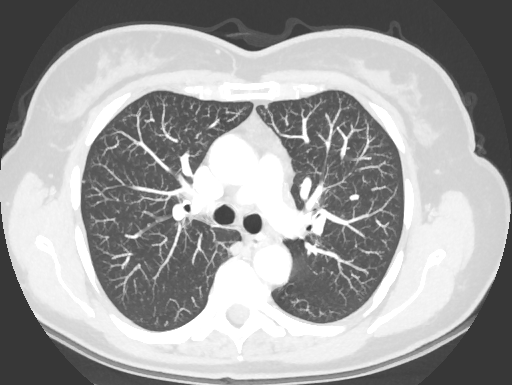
Chest CT, 9 mm axial MIP, lung window settings.
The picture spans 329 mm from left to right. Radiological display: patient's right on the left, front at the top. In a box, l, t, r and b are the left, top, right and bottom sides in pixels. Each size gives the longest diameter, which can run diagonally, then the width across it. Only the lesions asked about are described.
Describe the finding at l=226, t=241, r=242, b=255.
Oval solid lesion, about 12 x 8 mm.